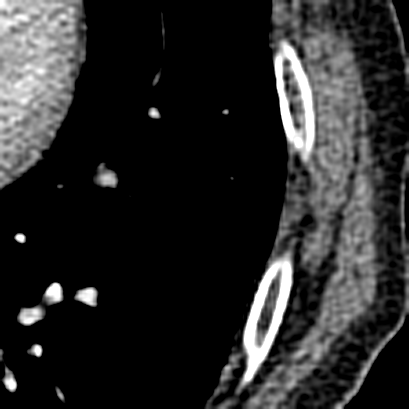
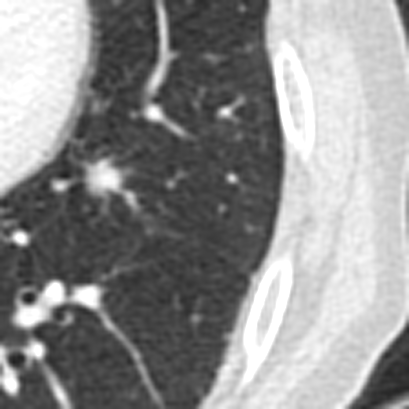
Chest CT, enlarged transverse slice, shown in a soft-tissue window and a lung window.
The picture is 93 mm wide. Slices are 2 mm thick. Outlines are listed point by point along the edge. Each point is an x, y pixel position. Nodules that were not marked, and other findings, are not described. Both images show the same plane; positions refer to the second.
Solid nodule in the lung, surrounded by aerated lung, about 10 by 8 mm. Its outline runs through (85, 172) (87, 191) (107, 196) (123, 194) (123, 177) (107, 161) (96, 161).